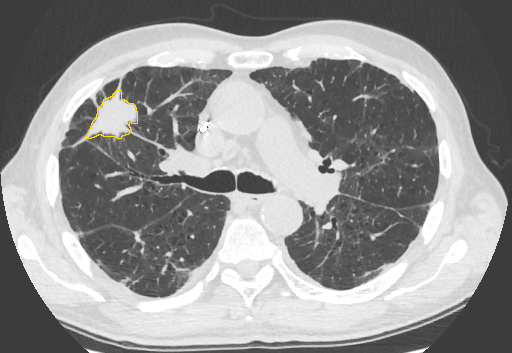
CT of the lungs, axial image, lung window (level -600, width 1600 HU).
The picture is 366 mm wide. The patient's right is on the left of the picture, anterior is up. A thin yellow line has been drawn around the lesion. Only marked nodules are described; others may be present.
On this image: There is a solid mass in the right lung, anteriorly, measuring about 41 x 28 mm.
Impression: 41 mm solid mass in the right lung.